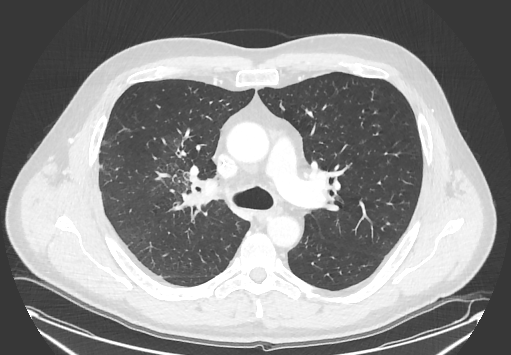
Chest CT with intravenous contrast, transverse slice, lung window settings.
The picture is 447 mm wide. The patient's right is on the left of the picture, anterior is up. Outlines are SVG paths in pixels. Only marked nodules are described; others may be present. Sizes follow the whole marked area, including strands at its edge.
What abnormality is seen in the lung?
A solid nodule is seen in the right lung; it measures about 2.7 x 2.6 cm on this slice.
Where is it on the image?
Its outline runs through M191 176V180L193 181L192 193L187 197L184 204L198 205L206 202L211 196L205 194L204 181H199L194 176Z.